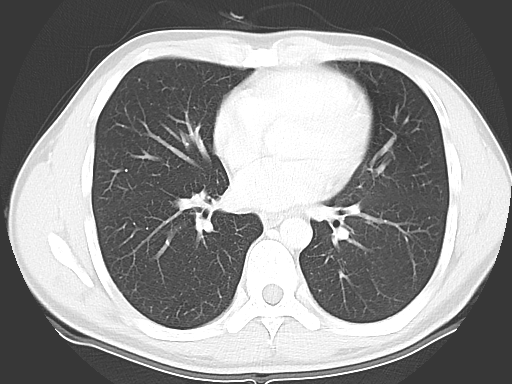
CT of the lungs, five axial slices from top to bottom, lung window.
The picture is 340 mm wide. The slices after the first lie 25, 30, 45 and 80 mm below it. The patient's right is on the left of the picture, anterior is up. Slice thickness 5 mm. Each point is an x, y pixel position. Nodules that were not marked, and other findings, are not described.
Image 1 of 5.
No marked nodule on this slice.
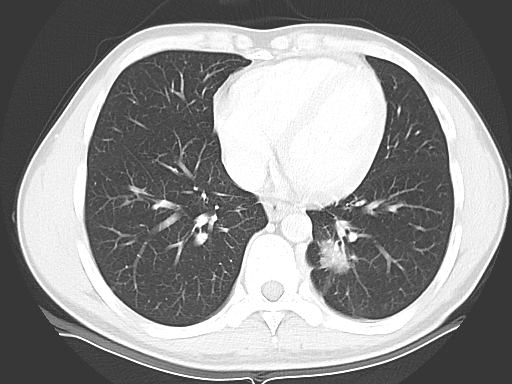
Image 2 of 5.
A solid nodule is seen in the left lower lung, posterior; it measures about 26 by 18 mm on this slice. Location on the image: (333, 261).
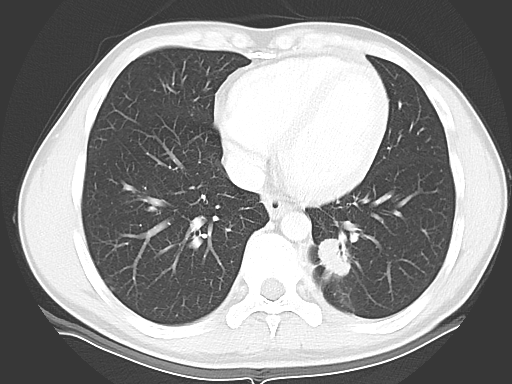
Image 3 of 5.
There is a solid nodule in the lower zone of the left lung, posteriorly, measuring about 27 by 18 mm. Position: (330, 255).
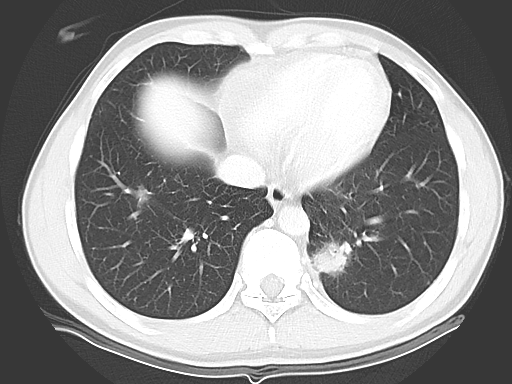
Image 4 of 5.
A solid nodule is seen in the left lower zone, posteriorly; it measures about 20 by 20 mm on this slice. Location on the image: (331, 260).
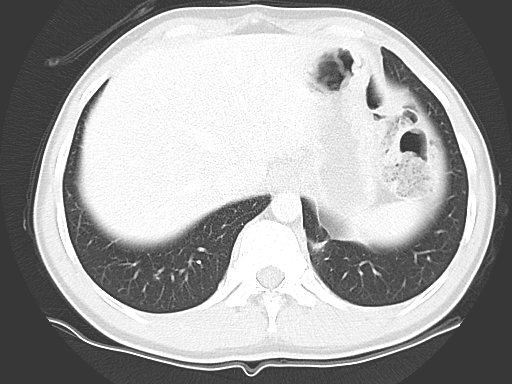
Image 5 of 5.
No nodule is recorded at this level.
Conclusion: Solid nodule in the lower zone of the left lung, up to 27 mm on these images.